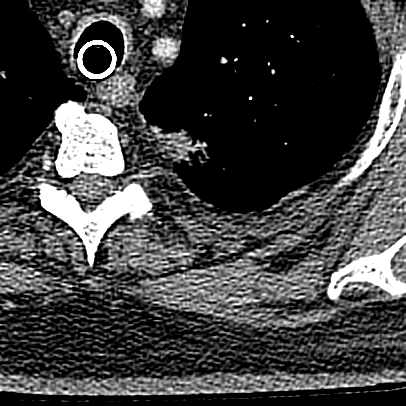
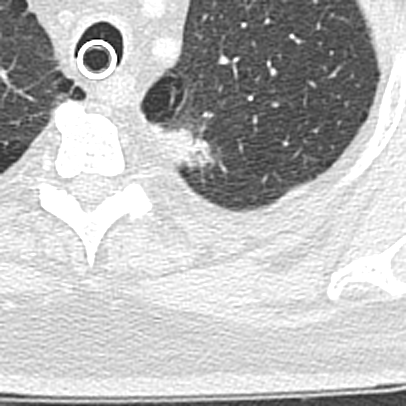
Chest CT, targeted transverse slice, shown in a soft-tissue window and a lung window.
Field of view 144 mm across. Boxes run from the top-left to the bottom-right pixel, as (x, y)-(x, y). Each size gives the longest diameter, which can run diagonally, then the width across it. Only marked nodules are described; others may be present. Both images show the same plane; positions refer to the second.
FINDINGS: A solid nodule is seen in the lung, against the mediastinum or hilum; it measures about 2.8 x 1.6 cm on this slice. It is of uniform soft-tissue density and hides the vessels within it. Position: (151, 121)-(216, 174).
Summary: Solid nodule in the lung, 2.8 cm.